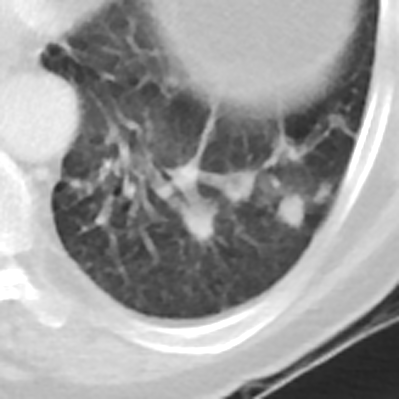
CT of the chest, series of three magnified axial images, cranial to caudal, lung window.
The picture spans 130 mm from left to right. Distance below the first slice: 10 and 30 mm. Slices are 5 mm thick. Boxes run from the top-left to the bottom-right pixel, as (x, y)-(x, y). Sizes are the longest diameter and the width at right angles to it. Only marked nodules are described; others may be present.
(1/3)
This slice shows two pulmonary nodules. (1) 14 by 14 mm solid lesion, within (179, 200)-(218, 242). (2) 12 by 11 mm solid lesion, within (221, 173)-(254, 206).
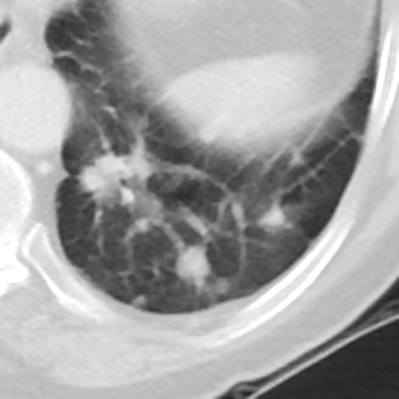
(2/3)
There are three pulmonary lesions on this slice. (1) Solid lesion, 32 by 24 mm, within (79, 146)-(162, 233). (2) Solid lesion, 14 by 13 mm, within (175, 243)-(213, 286). (3) 7 by 5 mm nodule, within (288, 153)-(303, 173).
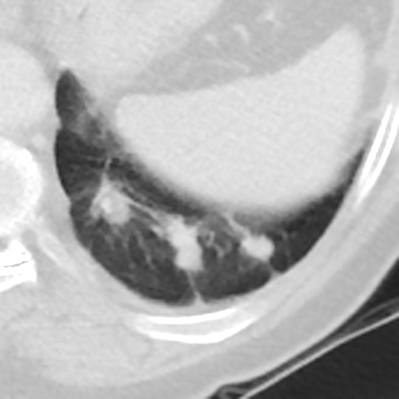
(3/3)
There are two pulmonary nodules on this slice. (1) Solid lesion, 19 by 13 mm, within (90, 178)-(139, 228). (2) Solid lesion, 22 by 12 mm, within (156, 217)-(208, 274).
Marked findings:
These slices show multiple lesions.